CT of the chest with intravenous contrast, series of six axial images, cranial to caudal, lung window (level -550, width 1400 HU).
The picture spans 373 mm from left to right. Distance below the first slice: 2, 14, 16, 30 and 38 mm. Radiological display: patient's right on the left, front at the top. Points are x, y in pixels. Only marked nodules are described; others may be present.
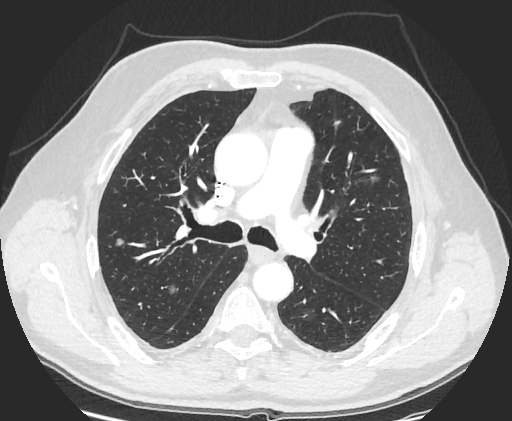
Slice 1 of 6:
Two nodules are seen on this slice. (1) Nodule, 0.6 x 0.5 cm, in the mid zone of the right lung, at (120, 242). (2) Nodule, 0.6 x 0.4 cm, in the right mid zone, posterior, surrounded by aerated lung, at (173, 289).
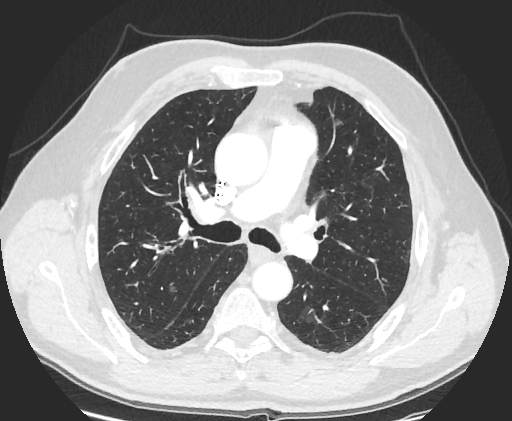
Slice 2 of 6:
A nodule is seen in the mid zone of the right lung, posterior; it measures about 0.4 x 0.3 cm on this slice. It lies at (172, 288).
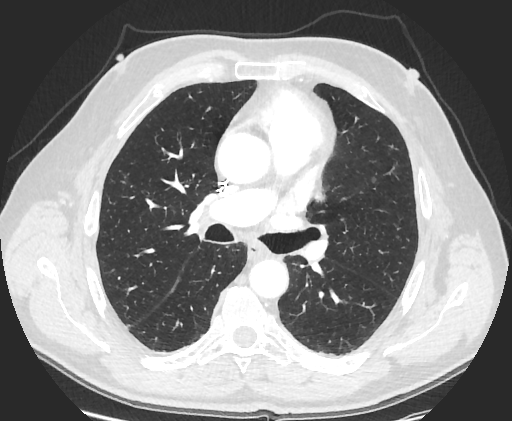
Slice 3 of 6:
Subsolid nodule in the left mid lung, about 1.1 x 0.8 cm. It is larger on the slices above. Location on the image: (321, 197).
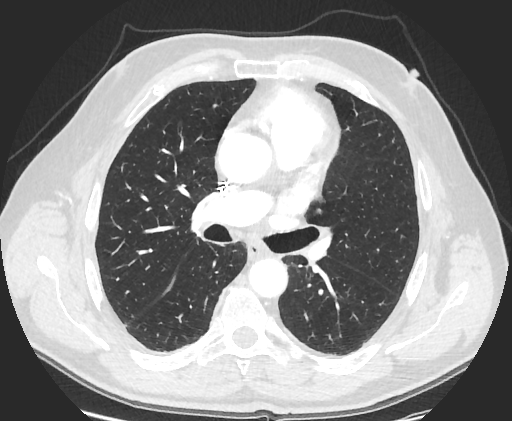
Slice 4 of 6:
This slice shows a nodule of about 0.5 x 0.4 cm in the mid zone of the left lung. It lies at (319, 211).
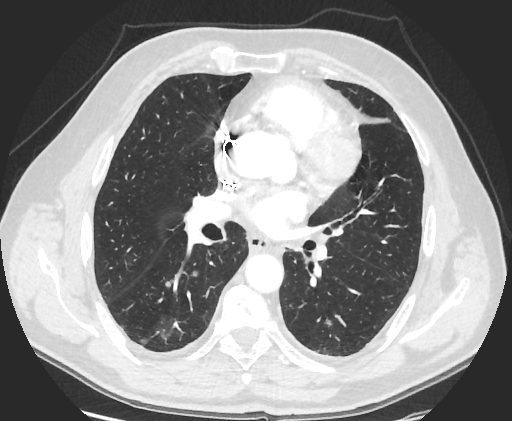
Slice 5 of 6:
Two nodules are seen on this slice. (1) 0.5 x 0.4 cm solid nodule in the right mid zone, posteriorly, at (168, 284). (2) Nodule, 0.4 x 0.4 cm, in the right mid zone, surrounded by aerated lung, at (195, 273).
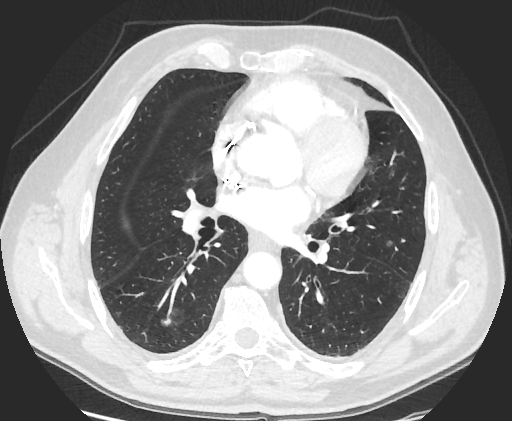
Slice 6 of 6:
This slice shows two pulmonary nodules. (1) 0.5 x 0.4 cm nodule in the right mid lung, posterior, at (168, 322). (2) 0.4 x 0.4 cm nodule in the left lung, at (390, 243).
IMPRESSION: These slices show multiple nodules in both lungs.